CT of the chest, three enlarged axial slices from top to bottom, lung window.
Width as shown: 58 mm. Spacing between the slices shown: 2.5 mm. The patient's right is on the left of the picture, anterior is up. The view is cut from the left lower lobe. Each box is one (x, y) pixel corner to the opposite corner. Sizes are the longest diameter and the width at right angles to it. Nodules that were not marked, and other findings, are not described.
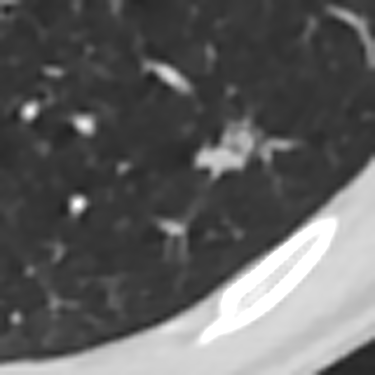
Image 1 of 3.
There is a nodule in the left lower lobe, measuring about 12 x 8 mm. Location on the image: (197, 122) to (266, 177).
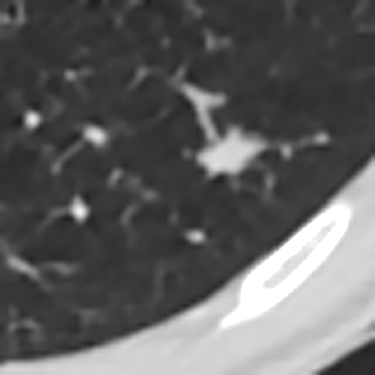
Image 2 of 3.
It measures about 12 x 8 mm on this slice. Position: (197, 127) to (271, 177).
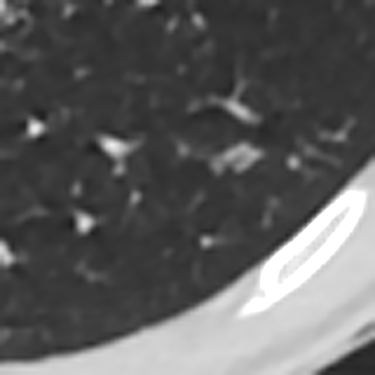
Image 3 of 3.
About 9 x 4 mm here. It is larger on the slices above. It lies within (213, 145) to (266, 172).
Impression: Nodule in the left lower lobe. It is 12 x 8 mm at its widest and spans 8 mm craniocaudally.